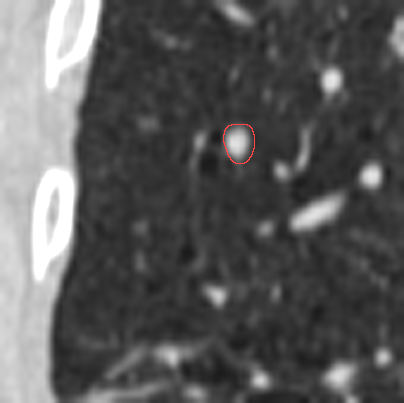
CT of the lungs, magnified coronal reconstruction, lung window settings.
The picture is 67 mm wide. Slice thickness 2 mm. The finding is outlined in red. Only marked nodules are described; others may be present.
On this image: Nodule in the lung, about 0.6 x 0.5 cm.